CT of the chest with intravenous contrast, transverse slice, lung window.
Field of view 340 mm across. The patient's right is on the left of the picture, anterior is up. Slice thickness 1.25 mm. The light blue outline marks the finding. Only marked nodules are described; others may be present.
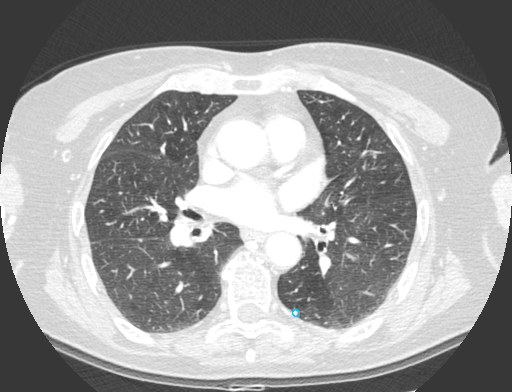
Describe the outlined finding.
There is a pulmonary nodule in the left lung, posterior, measuring about 4 mm.